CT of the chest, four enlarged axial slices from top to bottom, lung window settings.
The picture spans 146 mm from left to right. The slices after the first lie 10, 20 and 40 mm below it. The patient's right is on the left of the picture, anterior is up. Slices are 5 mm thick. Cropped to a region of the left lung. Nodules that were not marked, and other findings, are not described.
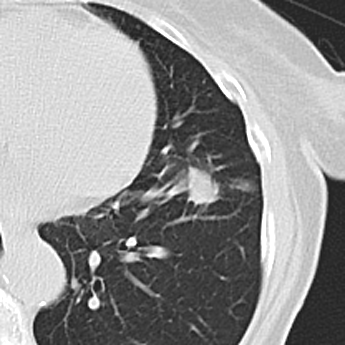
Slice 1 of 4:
A solid mass is seen in the left lung; it measures about 18 x 15 mm on this slice.
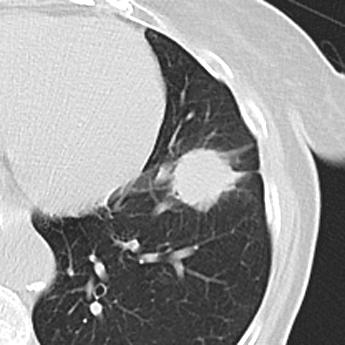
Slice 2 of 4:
The mass measures about 34 x 27 mm here.
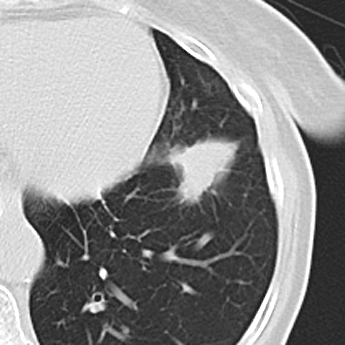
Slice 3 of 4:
The mass measures about 37 x 20 mm here.
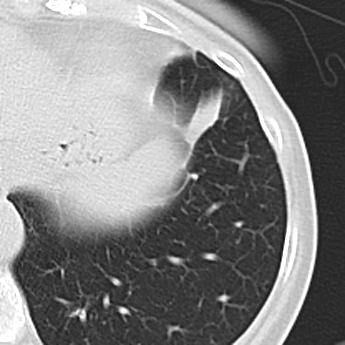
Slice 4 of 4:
At this level it is about 27 x 11 mm.
Impression: Solid mass in the left lung, up to 37 mm on these images.